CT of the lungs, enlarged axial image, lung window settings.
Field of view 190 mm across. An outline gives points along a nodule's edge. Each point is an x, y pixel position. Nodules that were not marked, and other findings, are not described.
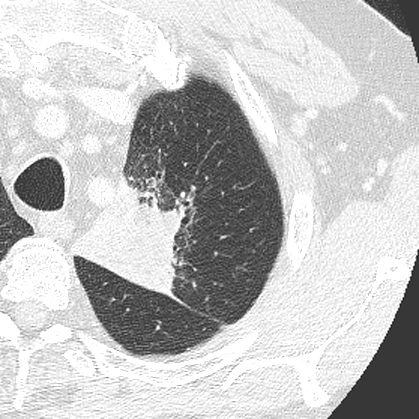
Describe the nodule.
There is a solid mass in the lung, against the mediastinum or hilum, measuring about 57 by 53 mm.
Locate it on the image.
Its outline runs through 119,177 114,202 99,212 71,253 139,289 168,293 181,214 176,209 164,212 152,194.